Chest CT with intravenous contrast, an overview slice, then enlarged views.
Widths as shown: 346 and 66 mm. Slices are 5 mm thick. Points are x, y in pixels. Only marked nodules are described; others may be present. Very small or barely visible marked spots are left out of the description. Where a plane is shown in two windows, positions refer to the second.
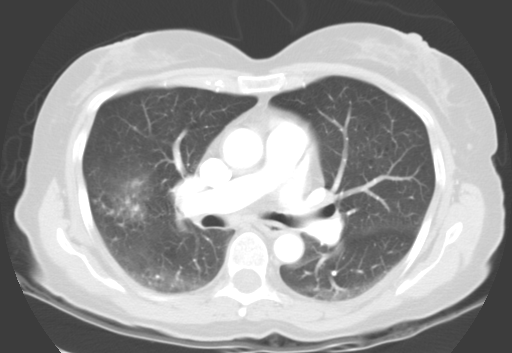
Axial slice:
There is a nodule in the right mid zone, posteriorly, subpleural, measuring about 3 mm. It lies at (115, 238).
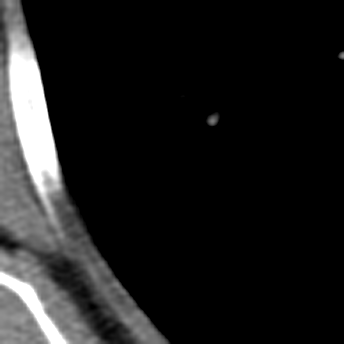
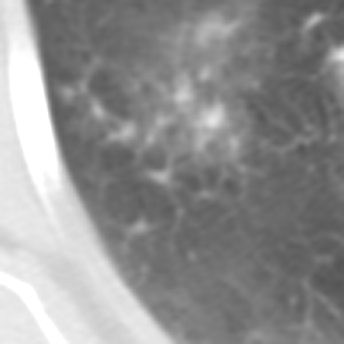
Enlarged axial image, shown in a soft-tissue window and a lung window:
Nodule in the lung, close to the pleura, about 3 mm. Distance to the pleura is about 6 mm. It lies at (138, 226).
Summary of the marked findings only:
Nodule in the right mid zone, up to 3 mm on these images.